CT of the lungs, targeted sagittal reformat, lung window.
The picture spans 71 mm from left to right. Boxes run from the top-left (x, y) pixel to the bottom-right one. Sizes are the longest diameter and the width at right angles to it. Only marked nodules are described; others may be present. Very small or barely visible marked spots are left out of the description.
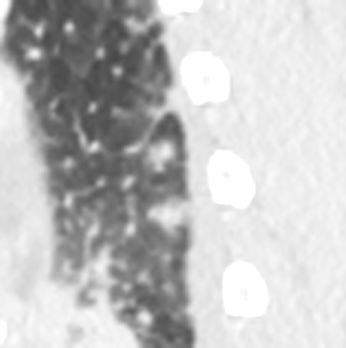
- Findings: A solid nodule is seen in the lung; it measures about 0.6 x 0.5 cm on this plane.
- Appearance: It is dense throughout, with no ground-glass part.
- Position: (150, 142) to (176, 161).
- Impression: 0.6 cm solid nodule in the lung.